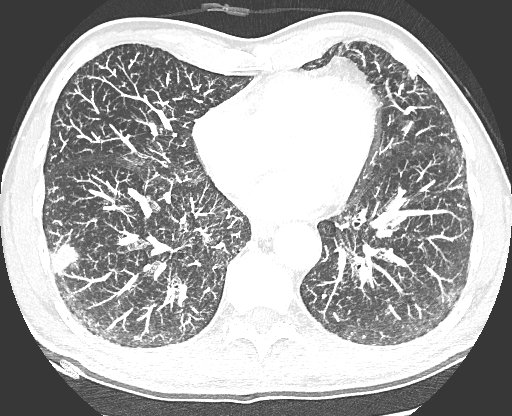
Chest CT, axial maximum intensity projection, 9 mm slab, lung window settings.
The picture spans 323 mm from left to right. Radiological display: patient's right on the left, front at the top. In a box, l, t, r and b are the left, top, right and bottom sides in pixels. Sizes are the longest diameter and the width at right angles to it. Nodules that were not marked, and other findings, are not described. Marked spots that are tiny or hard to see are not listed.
On this image: There is a solid pulmonary nodule in the right lower lung, measuring about 22 x 19 mm. Location on the image: l=50, t=242, r=79, b=276.
Impression: Right lower zone: solid pulmonary nodule, 22 mm.